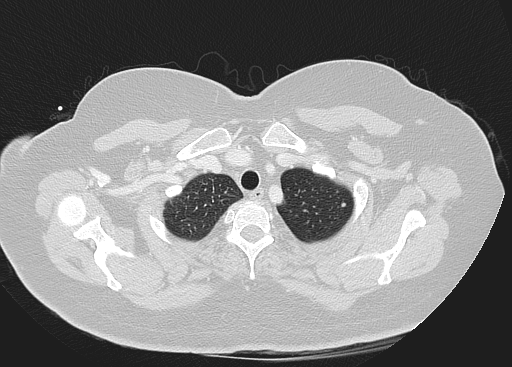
CT of the lungs, contrast-enhanced, transverse slice, lung window.
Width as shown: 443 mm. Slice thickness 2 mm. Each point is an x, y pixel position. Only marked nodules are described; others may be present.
Findings: Two nodules are seen on this slice. (1) 4 mm nodule in the left apical zone, at (338, 192). (2) Nodule, 6 by 4 mm, in the left apical lung, close to the pleura, at (344, 205).
IMPRESSION: Two pulmonary nodules in the left lung, the largest 6 mm on this slice.